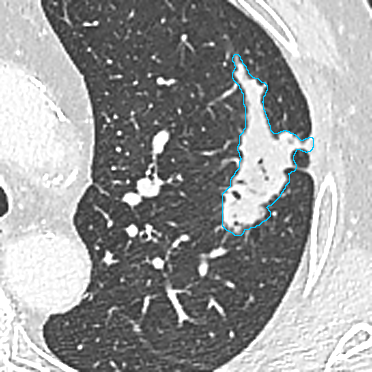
Chest CT, magnified transverse slice, lung window (level -600, width 1600 HU).
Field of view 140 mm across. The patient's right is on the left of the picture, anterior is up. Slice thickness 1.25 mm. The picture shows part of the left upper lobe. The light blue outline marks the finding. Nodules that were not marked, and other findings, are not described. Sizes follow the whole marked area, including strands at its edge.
- Findings: A mass is seen in the left upper lobe; it measures about 67 by 34 mm on this slice.